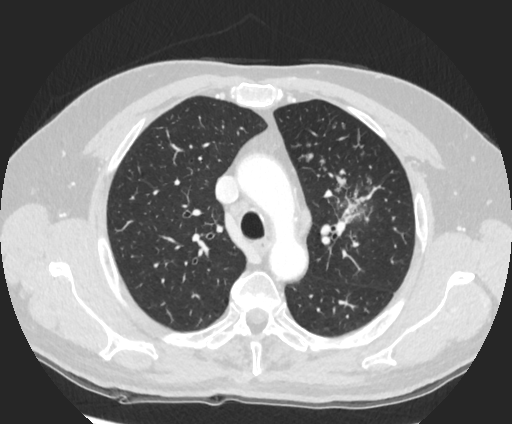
CT of the lungs, contrast-enhanced, axial image, lung window (level -500, width 1500 HU).
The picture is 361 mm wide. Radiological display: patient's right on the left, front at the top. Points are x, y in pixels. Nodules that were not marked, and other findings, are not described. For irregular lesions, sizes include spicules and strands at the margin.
This slice shows two pulmonary nodules. (1) Lung nodule, 0.7 x 0.4 cm, in the left upper lung, anterior, surrounded by aerated lung, at (310, 157). (2) 1.9 x 0.9 cm solid lung nodule in the left lung, at (349, 219).